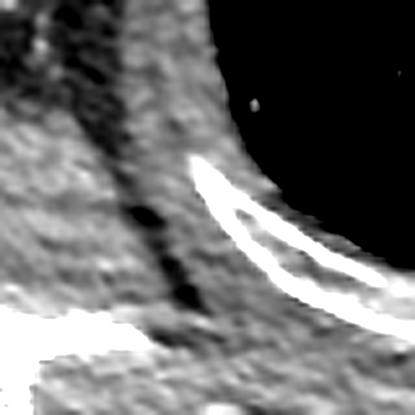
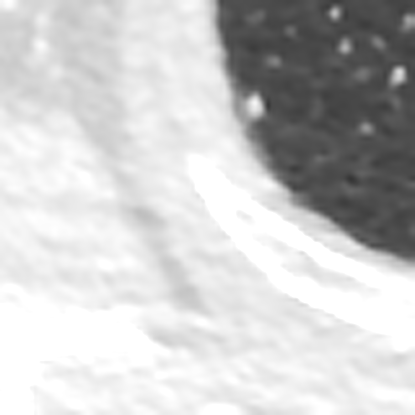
CT of the chest, magnified axial image, shown in a soft-tissue window and a lung window.
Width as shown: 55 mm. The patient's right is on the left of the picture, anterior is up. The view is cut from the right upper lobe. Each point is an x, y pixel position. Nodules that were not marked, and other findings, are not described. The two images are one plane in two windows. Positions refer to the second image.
FINDINGS: A pulmonary nodule is seen in the right upper lobe; it measures about 0.4 x 0.3 cm on this slice. Location on the image: (258, 113).
Impression: Pulmonary nodule in the right upper lobe, mean diameter 0.3 cm.